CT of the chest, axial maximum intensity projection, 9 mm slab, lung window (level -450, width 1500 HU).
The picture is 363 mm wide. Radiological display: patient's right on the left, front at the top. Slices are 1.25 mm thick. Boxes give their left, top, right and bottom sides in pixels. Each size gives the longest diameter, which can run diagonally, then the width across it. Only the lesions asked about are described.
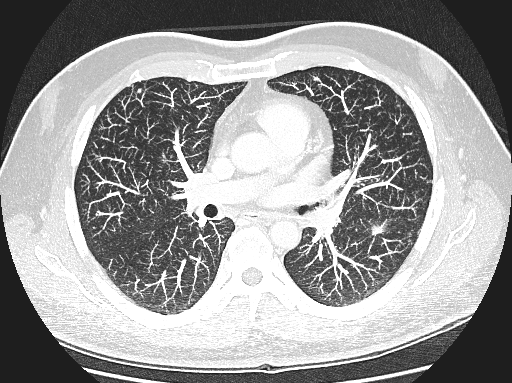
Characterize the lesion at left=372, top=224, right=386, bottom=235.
Solid pulmonary nodule in the left mid zone, about 12 by 8 mm.